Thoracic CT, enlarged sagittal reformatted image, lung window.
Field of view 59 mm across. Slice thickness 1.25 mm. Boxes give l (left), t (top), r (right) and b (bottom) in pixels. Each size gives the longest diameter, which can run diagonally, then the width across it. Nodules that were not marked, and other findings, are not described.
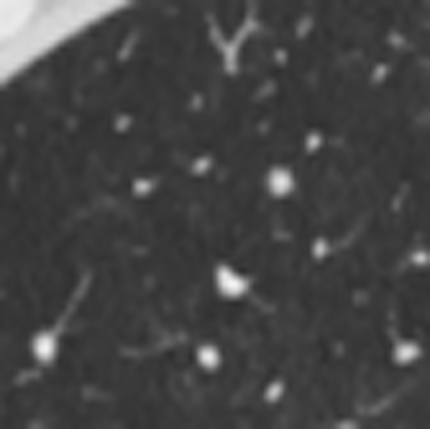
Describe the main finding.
This plane shows a nodule of about 0.4 x 0.4 cm in the lung.
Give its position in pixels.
Its bounding box is l=270, t=167, r=295, b=195.